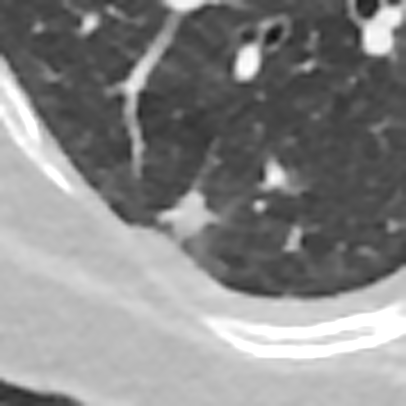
Chest CT, enlarged axial image, lung window (level -450, width 1500 HU).
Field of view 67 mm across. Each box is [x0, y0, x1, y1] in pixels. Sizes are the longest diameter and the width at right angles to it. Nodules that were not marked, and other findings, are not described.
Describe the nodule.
A solid nodule is seen in the lung, in contact with the chest wall pleura; it measures about 7 mm on this slice.
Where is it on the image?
It lies within [173, 201, 209, 241].